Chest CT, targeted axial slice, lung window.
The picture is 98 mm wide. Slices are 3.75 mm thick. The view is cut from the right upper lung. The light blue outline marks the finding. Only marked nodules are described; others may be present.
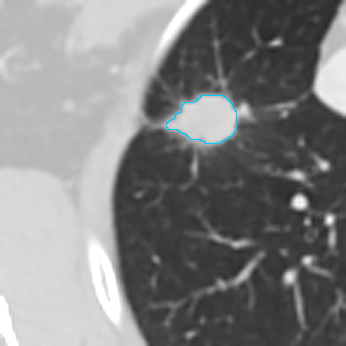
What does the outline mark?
Solid lung nodule in the right upper zone, peripheral, about 19 by 13 mm.
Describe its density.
It is dense throughout, with no ground-glass part.